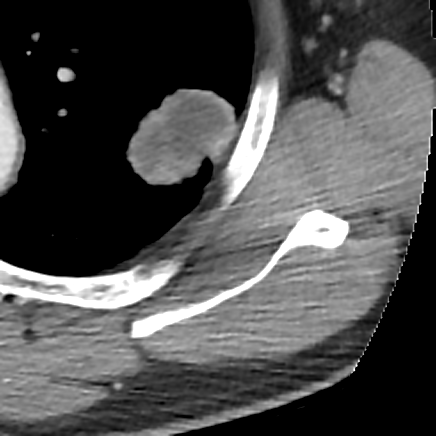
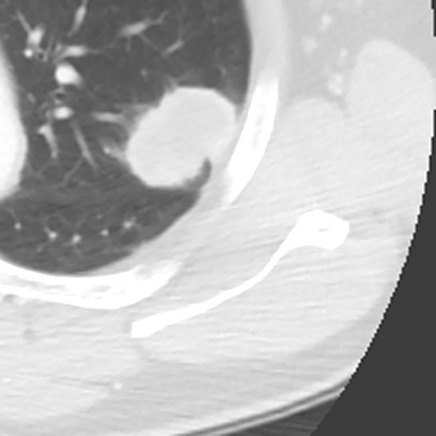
Chest CT, enlarged transverse slice, shown in a soft-tissue window and a lung window.
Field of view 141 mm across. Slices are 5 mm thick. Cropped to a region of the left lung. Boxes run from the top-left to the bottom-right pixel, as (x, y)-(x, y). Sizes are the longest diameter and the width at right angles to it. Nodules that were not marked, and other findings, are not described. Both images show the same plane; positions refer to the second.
A solid lung mass is seen in the left lung, in contact with the chest wall pleura; it measures about 3.9 x 2.9 cm on this slice. On the soft-tissue window it remains visible, about 10 HU. Its bounding box is (128, 87)-(239, 193).